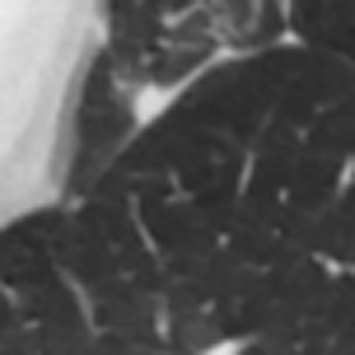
CT of the lungs, transverse slice, magnified, lung window (level -450, width 1500 HU).
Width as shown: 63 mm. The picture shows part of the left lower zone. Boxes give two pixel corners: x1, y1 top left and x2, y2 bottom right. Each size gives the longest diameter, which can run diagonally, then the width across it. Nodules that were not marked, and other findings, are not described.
- Findings: A solid nodule is seen in the left lower lung, surrounded by aerated lung; it measures about 9 by 6 mm on this slice.
- Position: x1=135 y1=84 x2=172 y2=130.